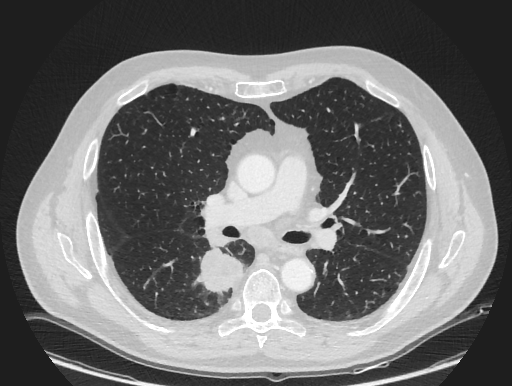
CT of the lungs, contrast-enhanced, axial image, lung window settings.
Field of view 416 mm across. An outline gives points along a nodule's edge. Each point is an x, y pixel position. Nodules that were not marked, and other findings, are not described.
There is a solid mass in the mid zone of the right lung, posterior, against the mediastinum or hilum, measuring about 4.0 x 3.8 cm. Outline: (212, 248) (208, 250) (203, 257) (201, 273) (198, 281) (201, 282) (210, 292) (228, 292) (241, 278) (243, 264) (238, 259) (223, 253) (220, 249).